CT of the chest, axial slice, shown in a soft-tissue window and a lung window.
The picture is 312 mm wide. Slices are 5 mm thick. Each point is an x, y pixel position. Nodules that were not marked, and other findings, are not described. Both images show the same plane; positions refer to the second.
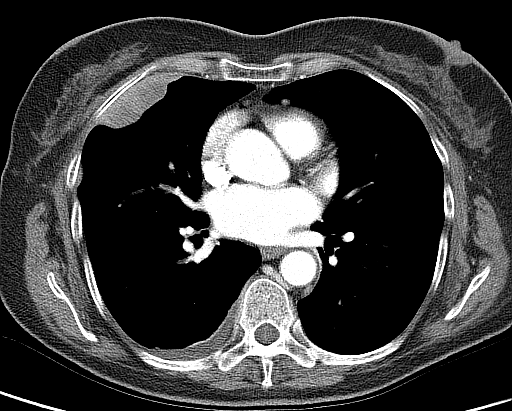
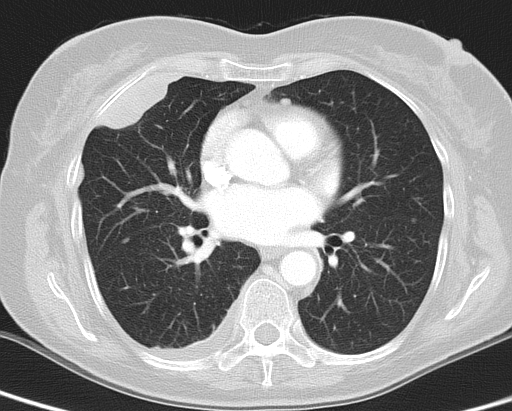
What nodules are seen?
There are three pulmonary lesions on this slice. (1) Elongated, band-like lesion, 61 by 20 mm, in the right lung, anterior, abutting the pleura, at (126, 112). (2) Nodule, 6 by 4 mm, in the left lung, anterior, at (286, 100). (3) Nodule, 4 mm, in the left lung, at (414, 221).